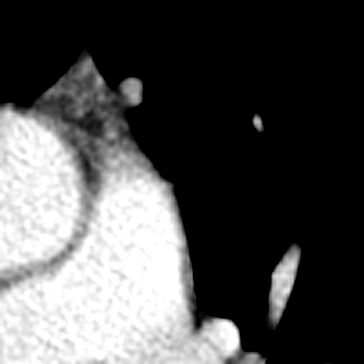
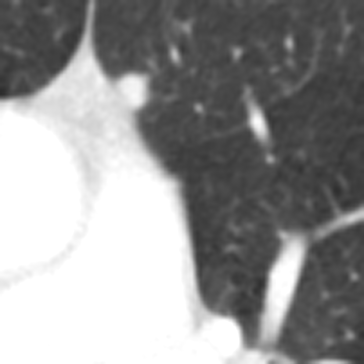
Chest CT, multiplanar views of a nodule.
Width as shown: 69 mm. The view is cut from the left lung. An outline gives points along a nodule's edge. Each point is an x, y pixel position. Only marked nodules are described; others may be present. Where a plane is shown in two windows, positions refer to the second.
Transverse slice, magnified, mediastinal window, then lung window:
A solid nodule is seen in the left lung, against the mediastinum or hilum; it measures about 0.7 x 0.6 cm on this slice. Outline: (124, 76) (119, 85) (124, 104) (137, 113) (146, 110) (149, 79).
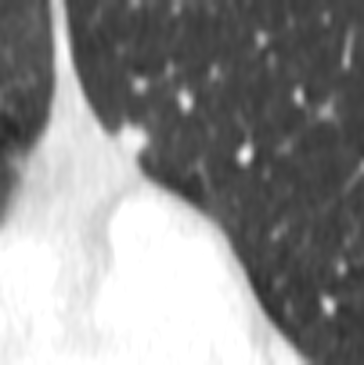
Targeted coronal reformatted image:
This plane shows a solid nodule of about 0.7 x 0.6 cm in the left lung. Its outline runs through (124, 127) (120, 143) (129, 157) (141, 158) (150, 141) (147, 129).
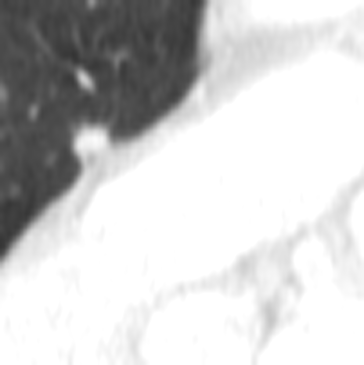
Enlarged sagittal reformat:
A solid nodule is seen in the left lung; it measures about 0.8 x 0.7 cm on this plane. Its edge follows (82, 126) (74, 136) (75, 150) (82, 158) (99, 158) (109, 140) (108, 128).
Conclusion: Solid nodule in the left lung. It has a volume of about 170 mm³ and a craniocaudal extent of 6 mm.